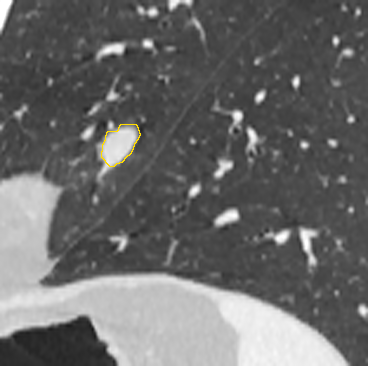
CT of the chest, sagittal reconstruction, magnified, lung window.
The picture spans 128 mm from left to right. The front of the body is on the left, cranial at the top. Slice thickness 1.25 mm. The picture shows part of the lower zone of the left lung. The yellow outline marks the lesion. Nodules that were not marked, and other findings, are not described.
- Findings: A solid nodule is seen in the left lower lung; it measures about 1.6 x 1.0 cm on this plane.
- Impression: Left lower lung: solid nodule, 1.6 cm.